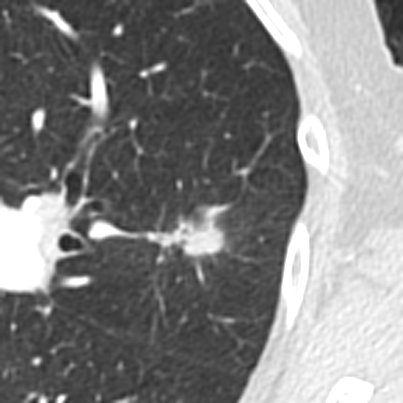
Chest CT, enlarged transverse slice, lung window.
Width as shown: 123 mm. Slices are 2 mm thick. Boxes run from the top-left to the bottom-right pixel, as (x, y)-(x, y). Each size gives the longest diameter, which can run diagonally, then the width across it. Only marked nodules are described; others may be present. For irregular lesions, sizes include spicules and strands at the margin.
FINDINGS: There is a solid nodule in the lung, measuring about 20 by 11 mm. Its bounding box is (162, 221)-(226, 256).